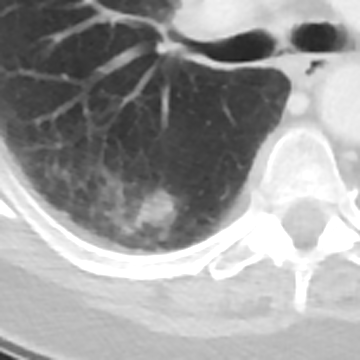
Thoracic CT, four magnified axial slices from top to bottom, lung window (level -450, width 1500 HU).
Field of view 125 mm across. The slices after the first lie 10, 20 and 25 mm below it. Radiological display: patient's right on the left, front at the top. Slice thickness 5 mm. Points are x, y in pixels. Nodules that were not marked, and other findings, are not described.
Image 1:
Solid mass in the lung, about 18 by 13 mm.
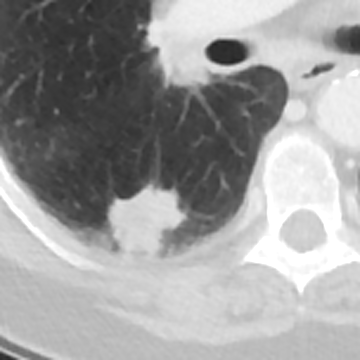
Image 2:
There is a solid mass in the lung, measuring about 29 by 24 mm.
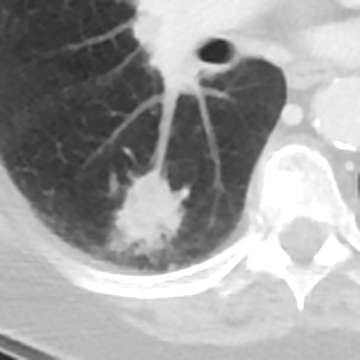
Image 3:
Solid mass in the lung, about 35 by 28 mm. It is of uniform soft-tissue density and hides the vessels within it.
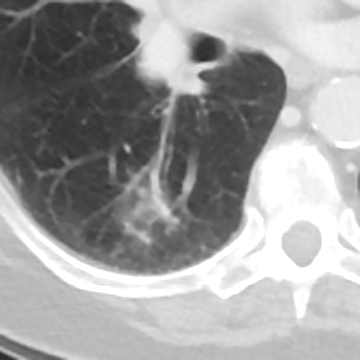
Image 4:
This slice shows two pulmonary nodules. (1) 25 by 21 mm solid mass, at (153, 204). (2) Solid mass, 22 by 20 mm, at (166, 58).
Conclusion: Two lesions are seen on these slices.